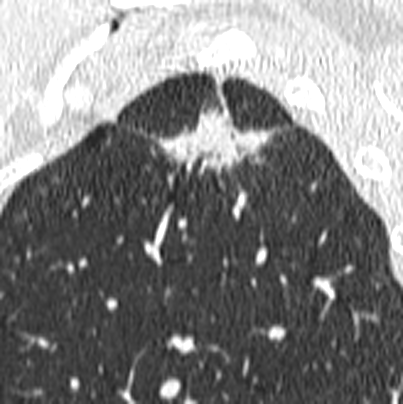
Thoracic CT, sagittal reformat, magnified, lung window (level -550, width 1400 HU).
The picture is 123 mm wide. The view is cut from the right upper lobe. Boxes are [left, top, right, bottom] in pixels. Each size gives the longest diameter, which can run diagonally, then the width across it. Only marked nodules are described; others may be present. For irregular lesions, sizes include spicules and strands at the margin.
This plane shows an irregular solid lung mass of about 35 x 22 mm in the right upper lobe. It is dense throughout, with no ground-glass part. Location on the image: [155, 99, 268, 170].